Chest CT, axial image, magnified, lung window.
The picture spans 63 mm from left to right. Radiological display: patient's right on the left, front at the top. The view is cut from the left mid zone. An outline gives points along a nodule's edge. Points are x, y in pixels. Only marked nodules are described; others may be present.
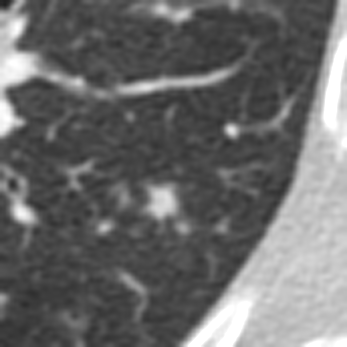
- Findings: There is a solid nodule in the left mid zone, measuring about 8 x 6 mm.
- Position: Its edge follows 175,186 159,186 146,207 157,223 180,212 181,194.